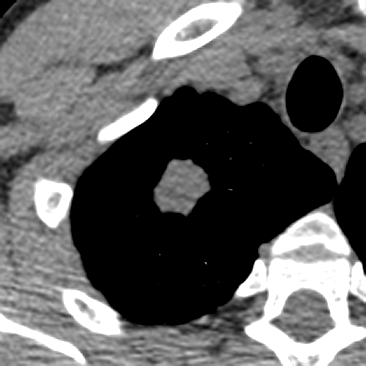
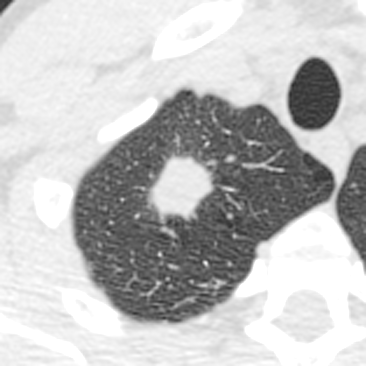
CT of the chest, magnified transverse slice, shown in a soft-tissue window and a lung window.
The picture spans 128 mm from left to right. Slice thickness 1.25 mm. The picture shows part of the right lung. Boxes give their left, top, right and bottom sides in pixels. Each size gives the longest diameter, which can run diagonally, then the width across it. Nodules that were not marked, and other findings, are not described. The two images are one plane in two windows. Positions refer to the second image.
FINDINGS: This slice shows a solid pulmonary nodule of about 25 by 24 mm in the right lung. It is of uniform soft-tissue density and hides the vessels within it. Its bounding box is left=147, top=154, right=215, bottom=220.
Summary: Solid pulmonary nodule in the right lung, 25 mm.